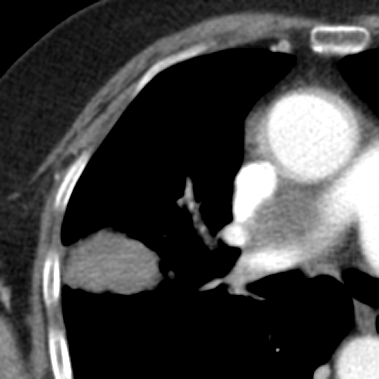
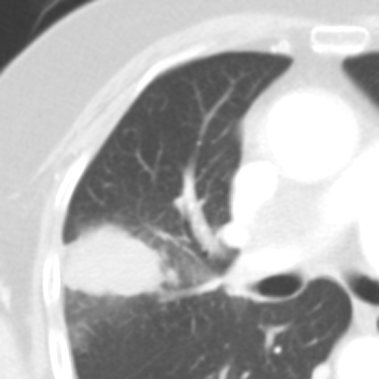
CT of the lungs, magnified axial slice, mediastinal window, then lung window.
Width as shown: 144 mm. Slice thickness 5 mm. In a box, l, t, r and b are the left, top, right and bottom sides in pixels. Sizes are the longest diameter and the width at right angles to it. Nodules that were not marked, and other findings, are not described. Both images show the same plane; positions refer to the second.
{"findings": "There is a solid mass in the lung, abutting the pleura, measuring about 4.4 x 3.0 cm.", "appearance": "On the soft-tissue window it remains visible, about 20 HU.", "position": "It lies within l=64, t=224, r=176, b=297.", "impression": "Solid mass in the lung, 4.4 cm."}